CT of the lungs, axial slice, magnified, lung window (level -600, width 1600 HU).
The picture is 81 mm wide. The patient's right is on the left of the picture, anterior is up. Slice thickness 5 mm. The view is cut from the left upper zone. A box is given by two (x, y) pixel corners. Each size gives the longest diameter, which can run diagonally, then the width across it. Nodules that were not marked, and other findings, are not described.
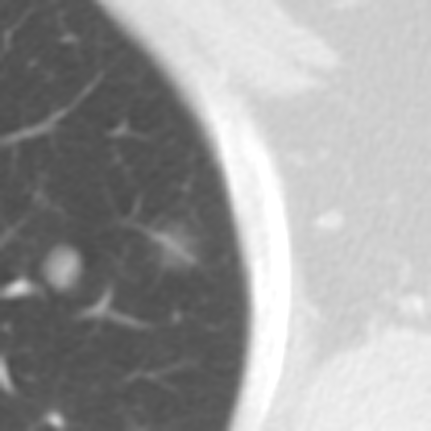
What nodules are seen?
There are two pulmonary nodules on this slice. (1) Nodule, 9 x 6 mm, in the left lung, surrounded by aerated lung, within (50, 249)-(78, 293). (2) Solid nodule, 8 mm, in the left upper lung, within (162, 232)-(198, 268).